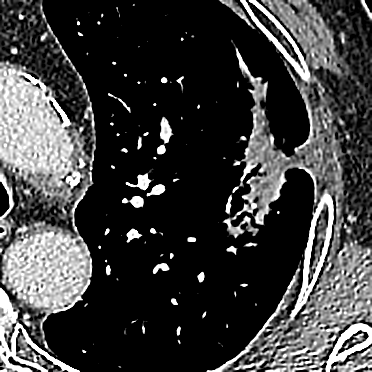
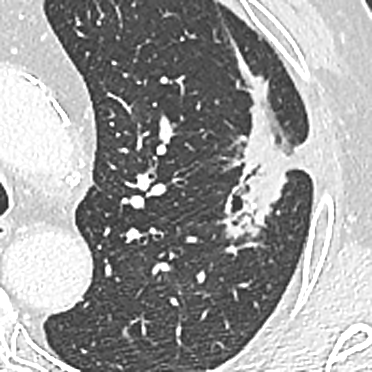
Thoracic CT, targeted transverse slice, shown in a soft-tissue window and a lung window.
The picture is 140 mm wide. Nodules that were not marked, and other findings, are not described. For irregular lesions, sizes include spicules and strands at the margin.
Findings: Mass in the lung, about 74 x 36 mm.
Summary: Mass in the lung, 74 mm.